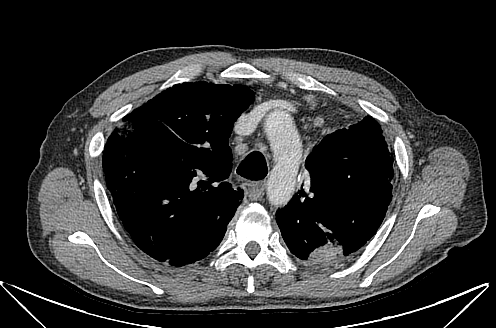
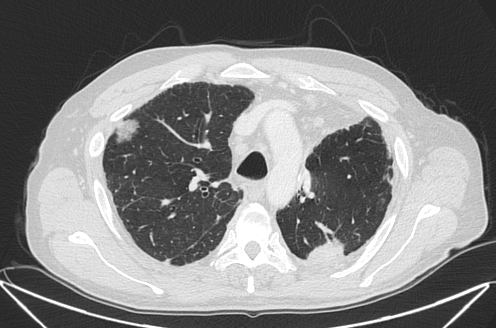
Chest CT, transverse slice, shown in a soft-tissue window and a lung window.
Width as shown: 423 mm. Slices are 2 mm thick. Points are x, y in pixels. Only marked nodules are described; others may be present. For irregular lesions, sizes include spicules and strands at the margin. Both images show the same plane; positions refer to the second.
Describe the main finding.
Nodule in the right upper lobe, anteriorly, against the costal pleura, about 24 x 17 mm.
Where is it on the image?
Location on the image: (126, 129).